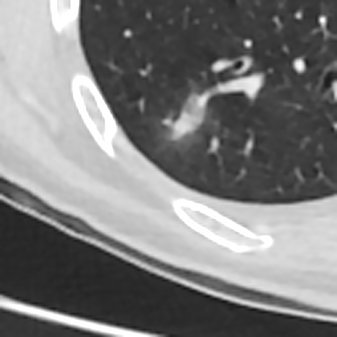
CT of the lungs, targeted axial slice, lung window (level -450, width 1500 HU).
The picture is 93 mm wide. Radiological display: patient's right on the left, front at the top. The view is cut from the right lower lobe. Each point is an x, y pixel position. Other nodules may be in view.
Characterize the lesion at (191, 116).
Solid pulmonary nodule in the right lower lobe, close to the pleura, about 0.9 x 0.5 cm.